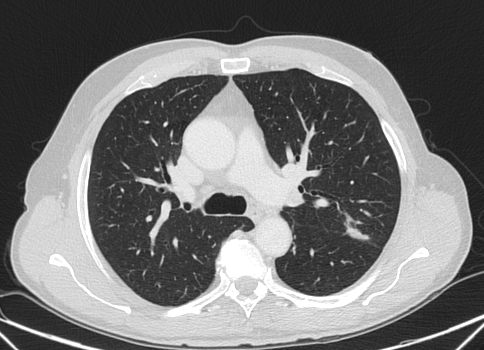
CT of the chest, axial image, lung window settings.
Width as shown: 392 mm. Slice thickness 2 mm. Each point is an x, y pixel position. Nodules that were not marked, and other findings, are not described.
A solid nodule is seen in the left lung, posterior; it measures about 24 x 9 mm on this slice. It lies at (351, 232).